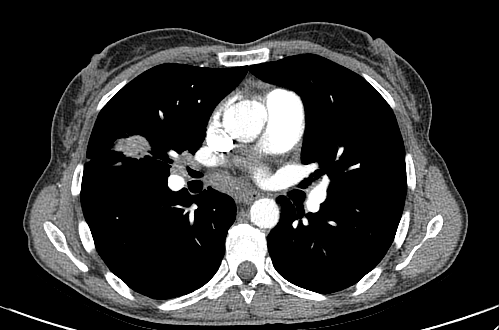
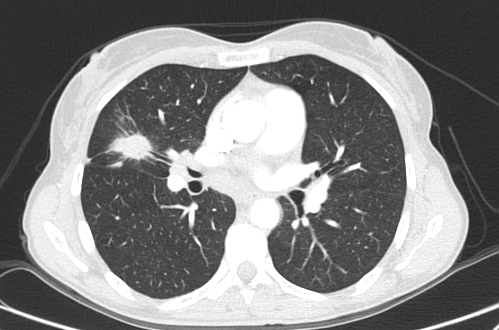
CT of the chest with intravenous contrast, transverse slice, mediastinal window, then lung window.
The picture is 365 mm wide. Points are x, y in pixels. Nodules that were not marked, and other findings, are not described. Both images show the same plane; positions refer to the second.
{"findings": "This slice shows a solid mass of about 31 x 21 mm in the right mid zone, surrounded by aerated lung.", "appearance": "It is dense throughout, with no ground-glass part. It is of soft-tissue attenuation, about 40 HU.", "position": "It lies at (136, 147).", "impression": "Solid mass in the right mid zone, 31 mm."}